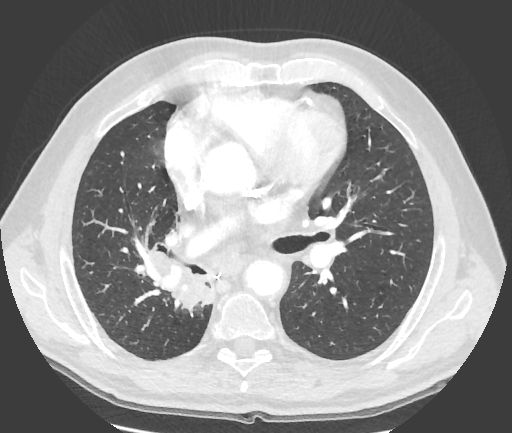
CT of the lungs, contrast-enhanced, transverse slice, lung window settings.
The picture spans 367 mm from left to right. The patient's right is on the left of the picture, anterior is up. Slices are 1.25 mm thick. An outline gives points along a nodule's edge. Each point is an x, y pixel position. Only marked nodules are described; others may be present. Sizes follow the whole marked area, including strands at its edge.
This slice shows a solid mass of about 27 by 21 mm in the right mid zone, posterior, against the mediastinum or hilum. It is of uniform soft-tissue density and hides the vessels within it. Its edge follows 179,297 183,309 191,310 201,299 203,300 201,305 212,303 215,293 204,285 200,287 192,281 192,284 181,291.